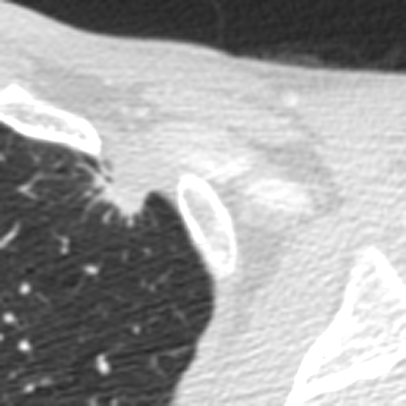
CT of the chest, magnified transverse slice, lung window.
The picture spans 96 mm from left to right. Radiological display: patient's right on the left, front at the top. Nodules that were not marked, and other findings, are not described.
Findings: There is a solid nodule in the lung, measuring about 15 by 11 mm.